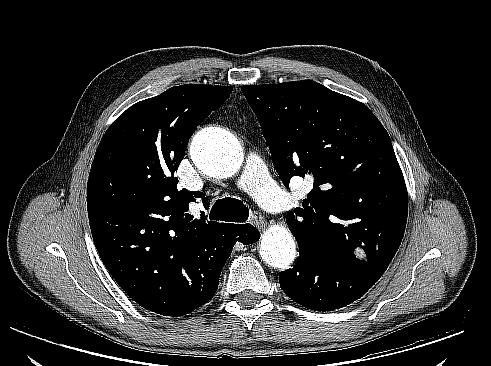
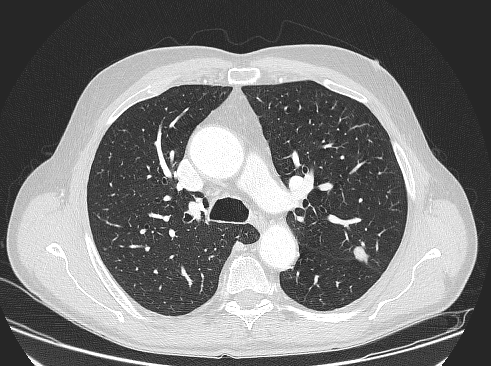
Chest CT with intravenous contrast, axial slice, mediastinal window, then lung window.
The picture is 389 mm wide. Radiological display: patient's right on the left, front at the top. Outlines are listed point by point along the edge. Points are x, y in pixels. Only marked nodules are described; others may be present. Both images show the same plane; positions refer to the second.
FINDINGS: Solid nodule in the left lung, posterior, about 15 x 9 mm. Outline: 358,246 354,249 356,258 358,258 366,263 368,260 368,257 365,251 360,246.
IMPRESSION: Left lung: solid nodule, 15 mm.